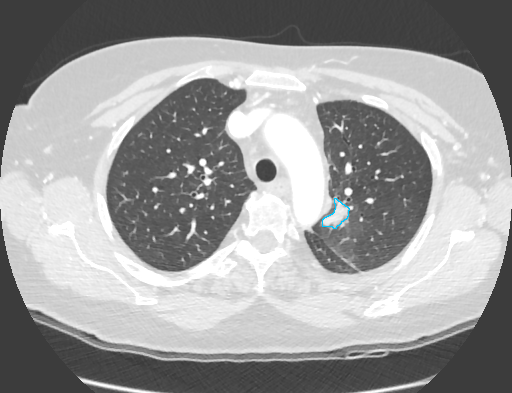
Chest CT with intravenous contrast, transverse slice through the upper lungs, lung window.
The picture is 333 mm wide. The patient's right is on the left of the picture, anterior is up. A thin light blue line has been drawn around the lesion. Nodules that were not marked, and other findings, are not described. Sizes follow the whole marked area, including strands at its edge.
On this image: A solid nodule is seen in the left upper lobe; it measures about 2.0 x 1.6 cm on this slice.